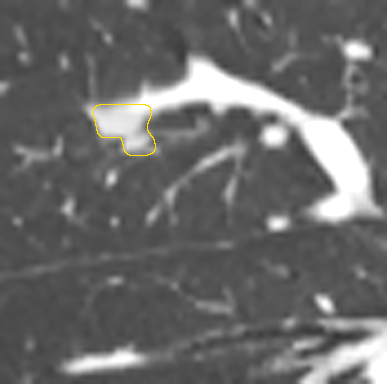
Thoracic CT, magnified sagittal reformatted image, lung window (level -600, width 1600 HU).
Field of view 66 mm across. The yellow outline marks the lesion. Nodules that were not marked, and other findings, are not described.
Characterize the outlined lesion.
Solid nodule in the lung, about 12 x 8 mm.